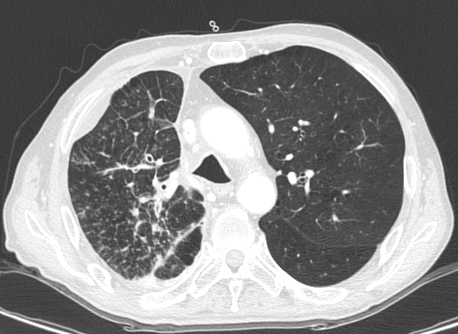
CT of the chest, series of four axial images, cranial to caudal, lung window settings.
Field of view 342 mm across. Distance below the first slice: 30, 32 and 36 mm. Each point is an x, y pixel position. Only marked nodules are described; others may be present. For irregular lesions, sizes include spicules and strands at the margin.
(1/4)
No nodule is recorded at this level.
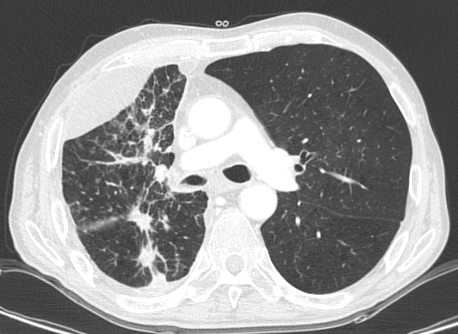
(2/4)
This slice shows a solid nodule of about 1.8 x 1.2 cm in the right lung, posteriorly. Location on the image: (147, 257).
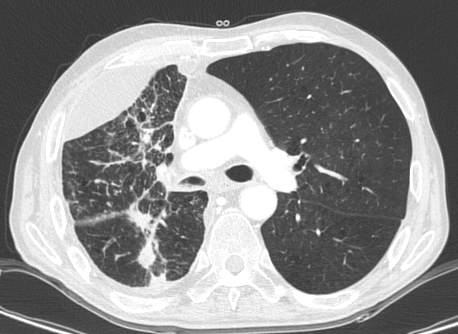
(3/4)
About 2.1 x 1.2 cm here. It is dense throughout, with no ground-glass part. Location on the image: (147, 257).
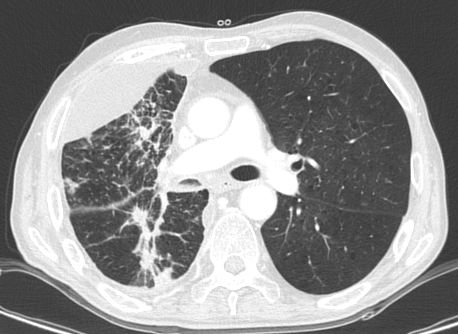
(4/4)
The nodule measures about 1.7 x 1.4 cm here. Location on the image: (147, 258).
IMPRESSION: Solid nodule in the right lung, up to 2.1 cm on these images.